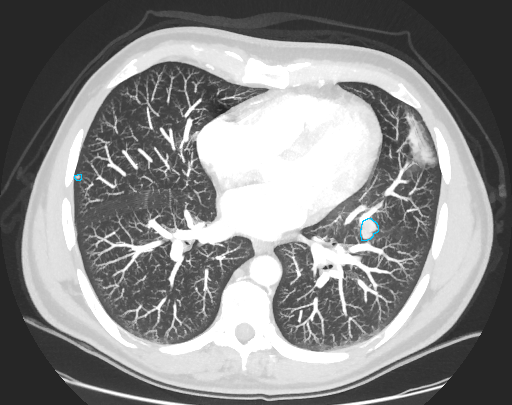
Thoracic CT with intravenous contrast, 11 mm axial MIP, lung window (level -500, width 1500 HU).
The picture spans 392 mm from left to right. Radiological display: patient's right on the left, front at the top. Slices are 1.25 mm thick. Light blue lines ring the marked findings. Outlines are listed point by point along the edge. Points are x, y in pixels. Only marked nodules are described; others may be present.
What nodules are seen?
This projection shows two pulmonary nodules. (1) 5 mm pulmonary nodule in the right lung, at (78, 177). (2) 17 by 13 mm solid pulmonary nodule in the left lung, outline 370,219 363,222 361,230 362,239 369,238 372,235 372,233 377,230 376,224.